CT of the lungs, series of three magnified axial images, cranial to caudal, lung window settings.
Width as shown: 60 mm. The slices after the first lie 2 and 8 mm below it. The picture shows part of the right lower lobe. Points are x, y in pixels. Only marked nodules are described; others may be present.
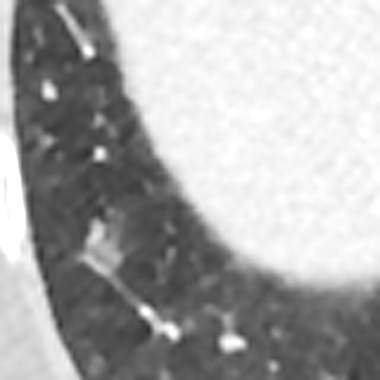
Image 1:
Solid pulmonary nodule in the right lower lobe, about 5 by 3 mm. It is larger on the slices below. It lies at (107, 252).
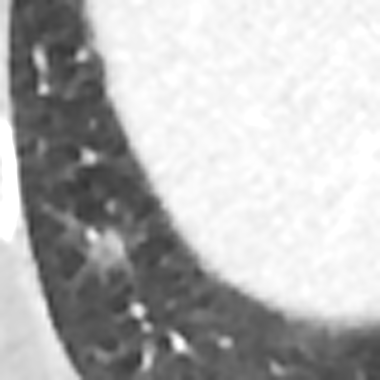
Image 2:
Solid pulmonary nodule in the right lower lobe, about 6 by 4 mm. Position: (110, 252).
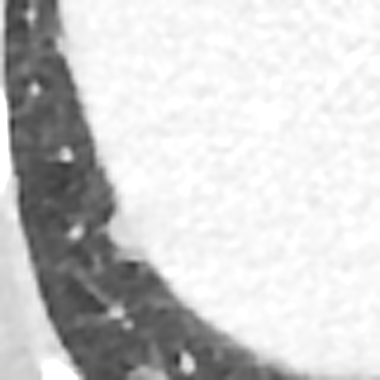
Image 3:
There is a solid pulmonary nodule in the right lower lobe, measuring about 8 by 4 mm. Position: (129, 250).
IMPRESSION: Solid pulmonary nodule in the right lower lobe, up to 8 mm on these images.